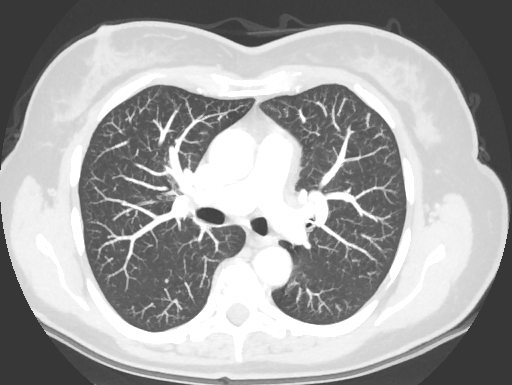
CT of the lungs, contrast-enhanced, axial maximum intensity projection, 9 mm slab, lung window (level -600, width 1500 HU).
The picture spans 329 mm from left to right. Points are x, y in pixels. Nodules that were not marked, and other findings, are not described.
FINDINGS: This projection shows a nodule of about 4 mm in the right mid lung, posteriorly. Location on the image: (167, 280).
Conclusion: 4 mm nodule in the right mid lung.